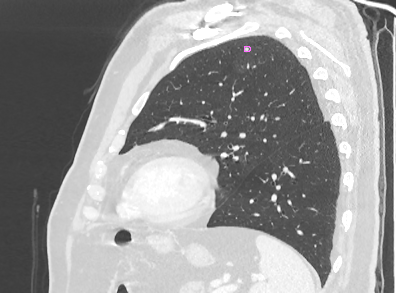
CT of the lungs with intravenous contrast, sagittal reconstruction, lung window (level -600, width 1600 HU).
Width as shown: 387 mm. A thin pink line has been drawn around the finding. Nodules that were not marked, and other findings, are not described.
On this image: A nodule is seen in the upper lobe; it measures about 0.5 x 0.4 cm on this plane.